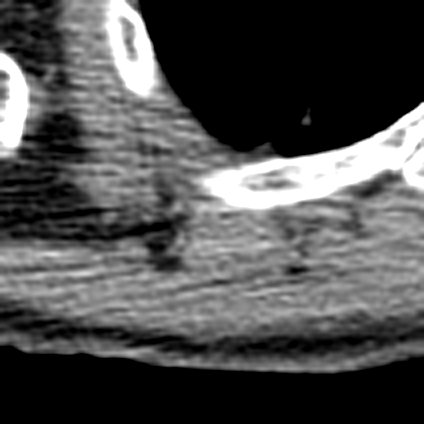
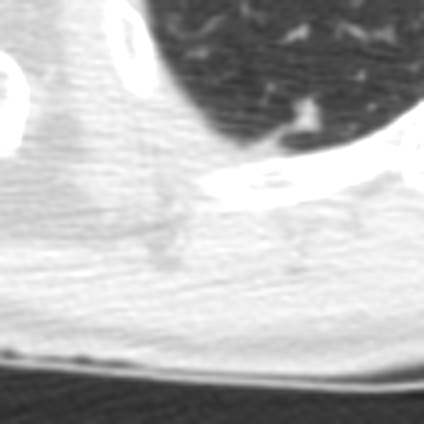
Chest CT, one lung nodule in several planes.
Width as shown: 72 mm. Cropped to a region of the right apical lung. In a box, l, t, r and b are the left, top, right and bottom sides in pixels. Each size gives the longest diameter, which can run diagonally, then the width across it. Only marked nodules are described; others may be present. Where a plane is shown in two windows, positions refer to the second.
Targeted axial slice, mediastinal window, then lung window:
There is a lung nodule in the right apical lung, measuring about 0.6 x 0.6 cm. It lies within l=288, t=100, r=323, b=133.
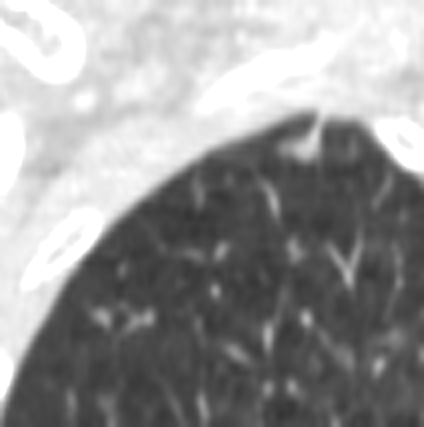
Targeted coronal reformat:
This plane shows a lung nodule of about 0.6 x 0.6 cm in the right apical zone. Its bounding box is l=290, t=133, r=323, b=161.
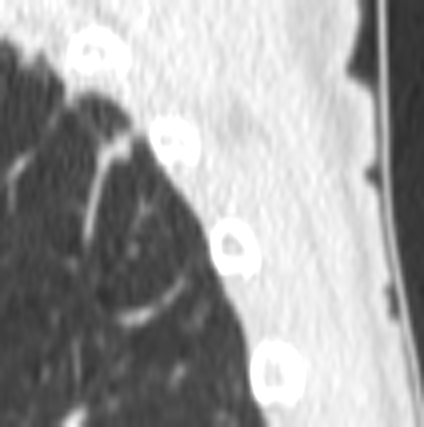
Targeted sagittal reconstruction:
There is a lung nodule in the apical zone of the right lung, measuring about 0.8 x 0.5 cm. Position: l=97, t=133, r=131, b=168.
Conclusion: Lung nodule in the right apical lung, up to 0.8 cm on these images.